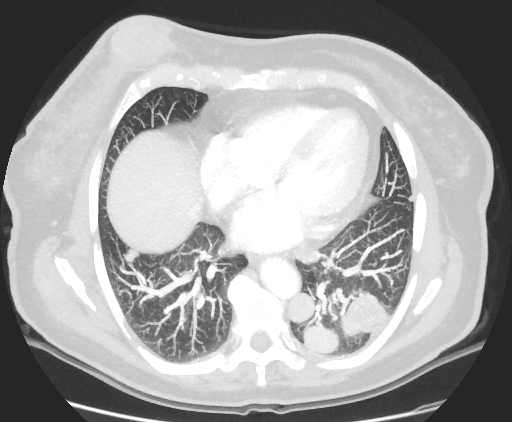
Chest CT, contrast-enhanced, axial maximum intensity projection, 10 mm slab, lung window.
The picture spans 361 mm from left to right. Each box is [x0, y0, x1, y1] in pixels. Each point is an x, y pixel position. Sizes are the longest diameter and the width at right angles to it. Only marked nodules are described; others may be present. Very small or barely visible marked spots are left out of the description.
On this image: At least five lesions are seen on this projection. (1) Solid nodule, 2.4 x 2.0 cm, in the basal zone of the left lung, posteriorly, within [286, 291, 315, 323]. (2) Solid nodule, 2.0 x 1.9 cm, in the basal zone of the left lung, within [293, 240, 320, 265]. (3) 2.7 x 2.2 cm solid nodule in the basal zone of the left lung, posterior, within [304, 325, 339, 355]. (4) 3.4 x 3.0 cm solid mass in the left basal lung, posterior, within [341, 293, 387, 336]. (5) 0.4 x 0.3 cm nodule in the basal zone of the left lung, at (411, 199).
IMPRESSION: Multiple pulmonary lesions in the left lung, up to 3.4 cm here.